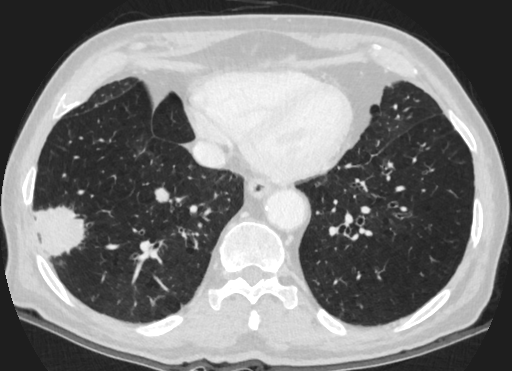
Thoracic CT, contrast-enhanced, whole-chest slice followed by magnified views.
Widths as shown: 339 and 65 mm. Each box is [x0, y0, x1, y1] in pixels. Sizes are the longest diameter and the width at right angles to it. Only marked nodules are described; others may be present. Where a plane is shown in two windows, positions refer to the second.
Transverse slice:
This slice shows two pulmonary lesions. (1) 37 x 33 mm solid mass in the right lower lobe, in contact with the chest wall pleura, within [35, 208, 83, 256]. (2) 10 x 10 mm solid nodule in the right lower lung, away from the chest wall, within [155, 189, 169, 203].
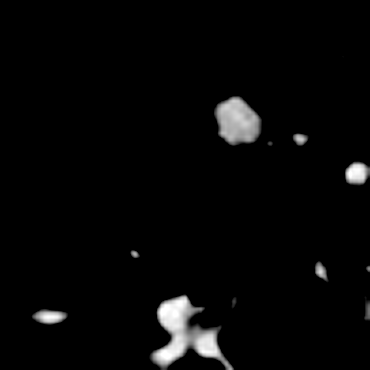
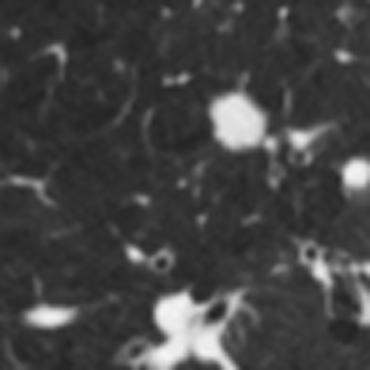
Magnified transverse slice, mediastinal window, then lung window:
Solid nodule in the lung, away from the chest wall, about 10 x 10 mm. It is dense throughout, with no ground-glass part. On the soft-tissue window it remains visible, about 90 HU. Its bounding box is [211, 98, 267, 154].
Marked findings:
Two lesions are seen on these slices in the right lung.